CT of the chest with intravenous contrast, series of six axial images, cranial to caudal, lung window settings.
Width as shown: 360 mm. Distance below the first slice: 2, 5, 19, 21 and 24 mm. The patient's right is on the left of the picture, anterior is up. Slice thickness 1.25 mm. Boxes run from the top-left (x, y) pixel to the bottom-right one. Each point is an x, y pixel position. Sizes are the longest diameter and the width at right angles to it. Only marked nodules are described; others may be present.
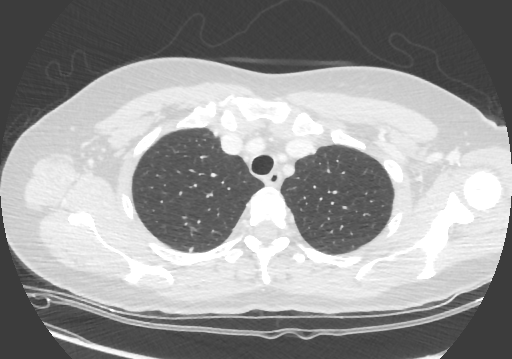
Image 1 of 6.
A pulmonary nodule is seen in the right lung, posteriorly, in contact with the chest wall pleura; it measures about 4 mm on this slice. It lies at (191, 249).
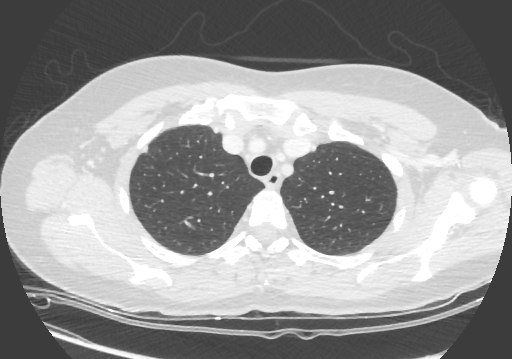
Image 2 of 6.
This slice shows a pulmonary nodule of about 7 by 4 mm in the right lung, anteriorly. Its bounding box is (140, 146) to (147, 153).
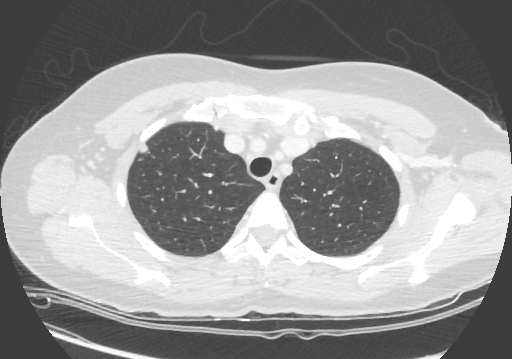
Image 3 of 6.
A pulmonary nodule is seen in the right lung, anterior, in contact with the chest wall pleura; it measures about 7 mm on this slice. It lies within (139, 143) to (147, 152).
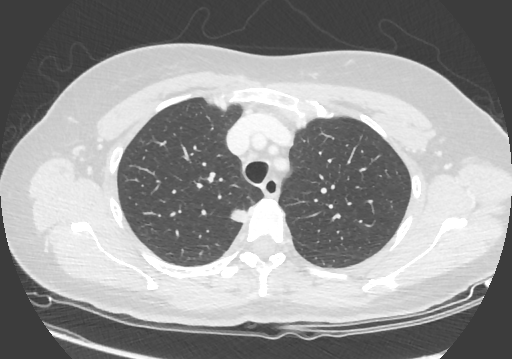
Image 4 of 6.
There is a solid pulmonary nodule in the right lung, measuring about 12 by 10 mm. It is larger on the slices below. It lies within (231, 210) to (246, 223).
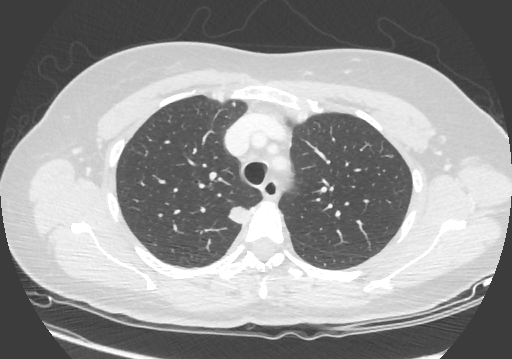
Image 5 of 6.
There are two pulmonary nodules on this slice. (1) Pulmonary nodule, 4 mm, in the right lung, anteriorly, at (233, 103). (2) Solid pulmonary nodule, 18 by 13 mm, in the right lung, within (229, 206) to (252, 223).
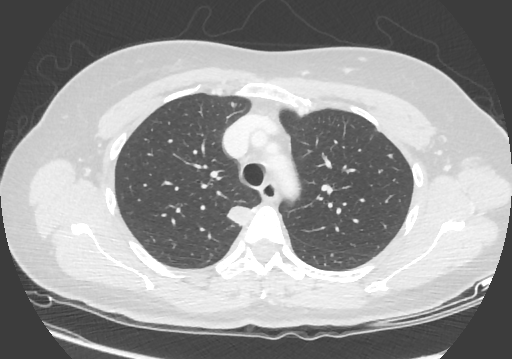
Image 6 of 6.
This slice shows three pulmonary nodules. (1) 4 mm pulmonary nodule in the right lung, anterior, at (233, 105). (2) 22 by 16 mm solid pulmonary nodule in the right lung, within (226, 206) to (256, 226). (3) Pulmonary nodule, 4 mm, in the left lung, anteriorly, peripheral, at (390, 157).
IMPRESSION: Multiple pulmonary nodules in both lungs.